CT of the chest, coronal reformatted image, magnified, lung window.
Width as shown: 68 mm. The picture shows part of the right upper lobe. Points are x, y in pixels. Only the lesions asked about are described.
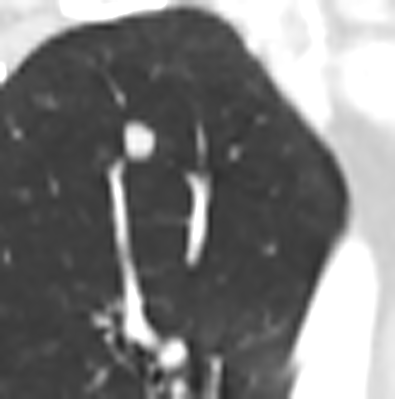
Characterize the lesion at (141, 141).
Solid nodule in the right upper lobe, about 7 mm.